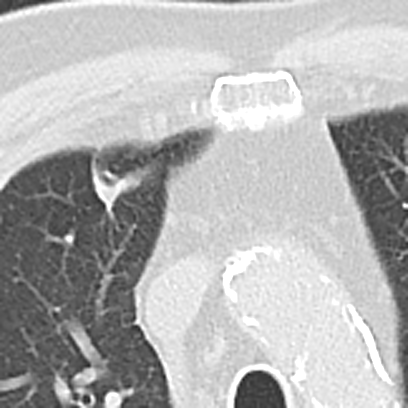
CT of the chest, series of four magnified axial images, cranial to caudal, lung window (level -600, width 1600 HU).
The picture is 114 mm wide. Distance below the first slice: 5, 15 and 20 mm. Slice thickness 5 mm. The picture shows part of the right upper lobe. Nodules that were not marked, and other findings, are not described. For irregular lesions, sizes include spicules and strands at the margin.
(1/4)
There is a solid nodule in the right upper lobe, measuring about 14 x 12 mm.
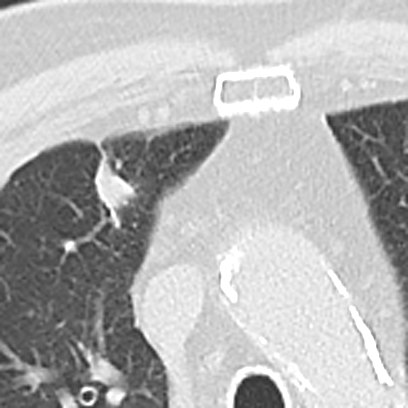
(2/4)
It measures about 16 x 11 mm on this slice. It is dense throughout, with no ground-glass part.
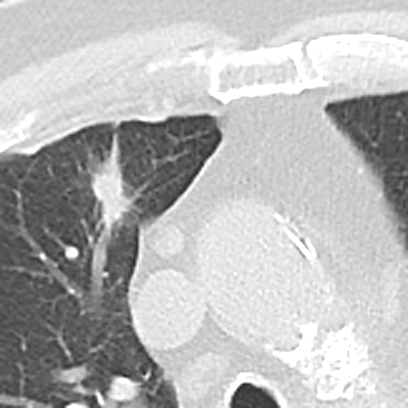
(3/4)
The nodule measures about 25 x 11 mm here.
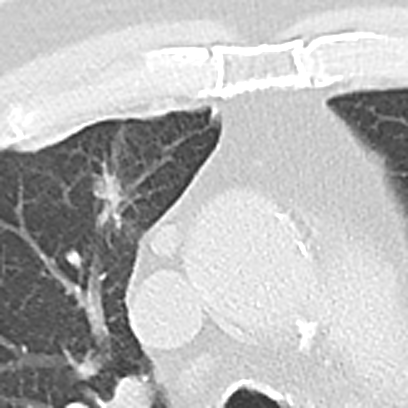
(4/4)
At this level it is about 11 x 8 mm.
Conclusion: Solid nodule in the right upper lobe, up to 25 mm on these images.